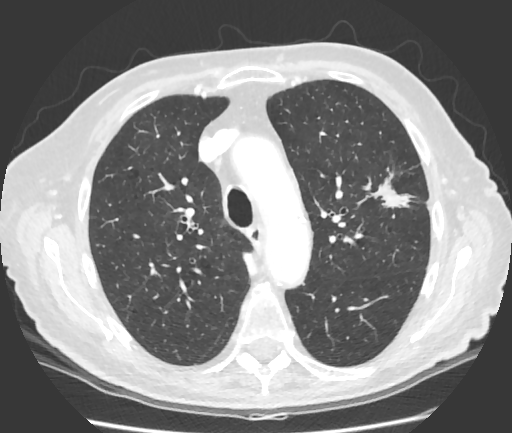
Thoracic CT, axial slice, lung window.
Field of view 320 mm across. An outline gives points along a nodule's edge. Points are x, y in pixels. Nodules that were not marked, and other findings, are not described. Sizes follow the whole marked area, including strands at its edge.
Findings: An irregular solid nodule is seen in the left upper lobe; it measures about 22 x 15 mm on this slice. It is of uniform soft-tissue density and hides the vessels within it. Its outline runs through 373,194 382,194 386,200 385,204 392,206 399,203 405,205 408,200 407,196 395,195 386,184 387,181.